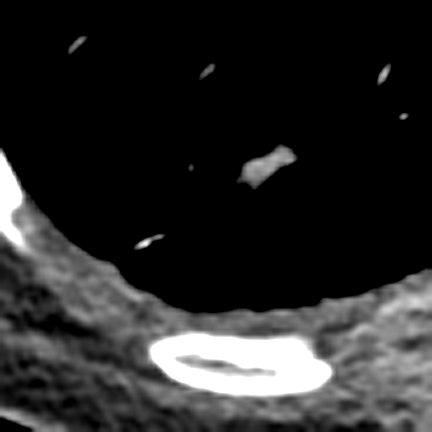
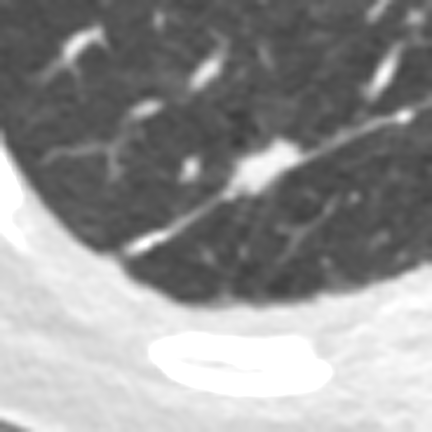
CT of the chest, magnified transverse slice, shown in a soft-tissue window and a lung window.
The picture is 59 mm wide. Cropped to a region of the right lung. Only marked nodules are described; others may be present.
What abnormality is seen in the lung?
This slice shows a solid pulmonary nodule of about 1.2 x 0.6 cm in the right lung.